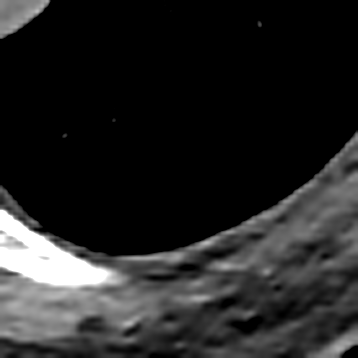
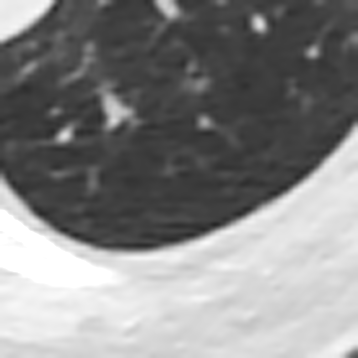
CT of the chest, targeted transverse slice, mediastinal window, then lung window.
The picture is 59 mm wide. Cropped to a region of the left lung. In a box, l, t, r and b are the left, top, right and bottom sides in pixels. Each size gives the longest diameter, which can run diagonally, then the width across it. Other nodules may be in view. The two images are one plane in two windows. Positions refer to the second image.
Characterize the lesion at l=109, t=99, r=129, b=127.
Nodule in the left lung, away from the chest wall, about 5 by 3 mm.